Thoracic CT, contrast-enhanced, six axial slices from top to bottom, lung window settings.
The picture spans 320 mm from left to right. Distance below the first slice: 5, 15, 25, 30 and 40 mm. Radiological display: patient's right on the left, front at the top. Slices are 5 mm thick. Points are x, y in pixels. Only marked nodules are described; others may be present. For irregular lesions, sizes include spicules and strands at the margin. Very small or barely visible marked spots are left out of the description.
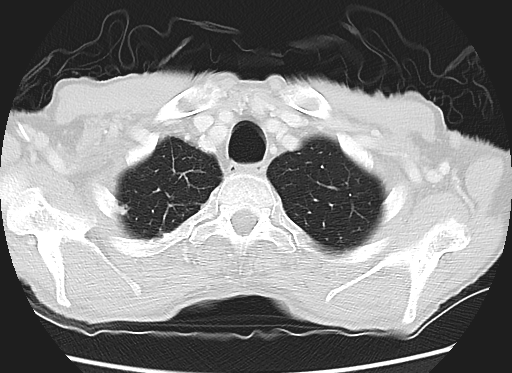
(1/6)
There is a nodule in the right upper lung, measuring about 0.8 x 0.7 cm. Position: (123, 209).
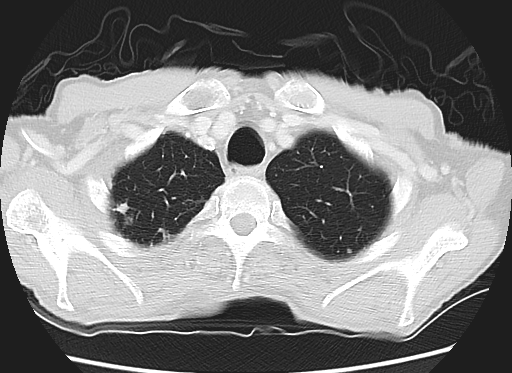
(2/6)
At least two nodules are seen on this slice. (1) Irregular nodule or cluster of touching nodules, 1.5 x 1.1 cm, in the upper zone of the right lung, close to the pleura, at (124, 208). (2) Nodule, 0.5 x 0.4 cm, in the left upper lung, posterior, against the costal pleura, at (350, 251).
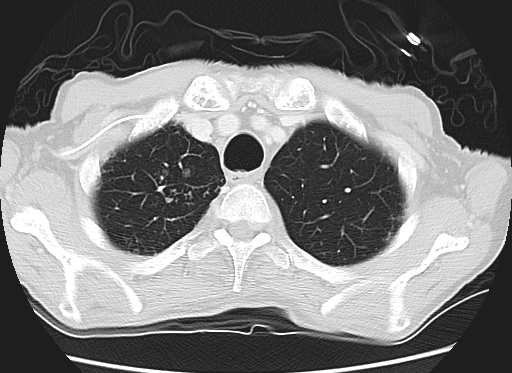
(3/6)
At least two nodules are seen on this slice. (1) 0.5 x 0.4 cm nodule in the upper zone of the right lung, at (165, 172). (2) Nodule, 0.5 x 0.4 cm, in the right upper zone, away from the chest wall, at (169, 200).
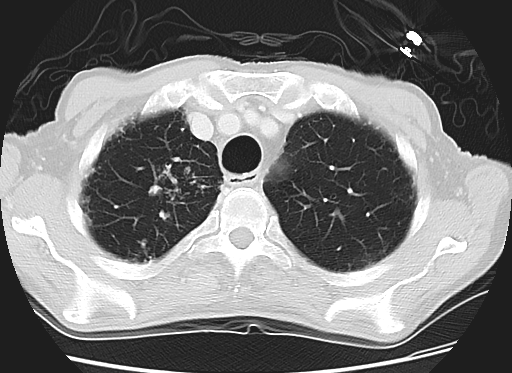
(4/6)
This slice shows at least three nodules. (1) 1.2 x 0.6 cm nodule in the right upper lung, posteriorly, peripheral, at (143, 242). (2) 1.0 x 0.7 cm lesion in the right upper lobe, at (154, 190). (3) 0.9 x 0.7 cm irregular nodule or cluster of touching nodules in the right upper zone, surrounded by aerated lung, at (165, 215).
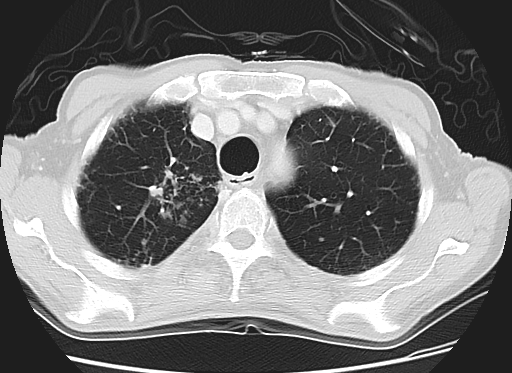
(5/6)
This slice shows at least four nodules. (1) Irregular nodule or cluster of touching nodules, 1.1 x 0.4 cm, in the right upper lung, posteriorly, at (144, 242). (2) Irregular nodule or cluster of touching nodules, 2.1 x 1.7 cm, in the right upper lobe, at (158, 191). (3) Irregular nodule or cluster of touching nodules, 1.0 x 0.7 cm, in the right upper zone, surrounded by aerated lung, at (167, 215). (4) 0.4 x 0.3 cm nodule in the upper zone of the left lung, posterior, away from the chest wall, at (322, 240).
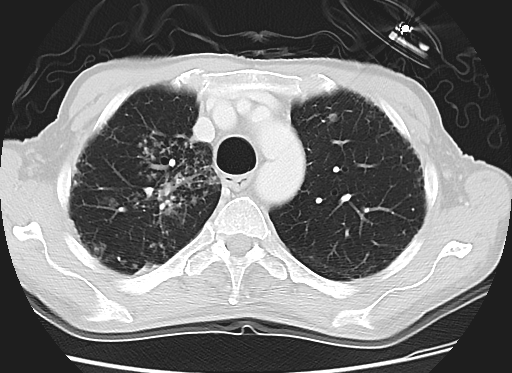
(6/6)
At least six lesions are seen on this slice. (1) Irregular nodule or cluster of touching nodules, 1.4 x 1.0 cm, in the upper zone of the right lung, posterior, against the costal pleura, at (98, 250). (2) 1.3 x 0.7 cm cluster of touching nodules or irregular nodule in the right upper lobe, at (168, 212). (3) Cluster of touching nodules or irregular nodule, 0.4 x 0.4 cm, in the right upper lung, away from the chest wall, at (182, 197). (4) 4.1 x 1.9 cm group of merging nodules or irregular mass in the right upper lobe, at (198, 177). (5) 0.6 x 0.4 cm nodule in the right upper lung, away from the chest wall, at (194, 199). (6) Nodule, 0.6 x 0.6 cm, in the upper zone of the left lung, anteriorly, at (333, 117).
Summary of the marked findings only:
Multiple pulmonary lesions in both lungs.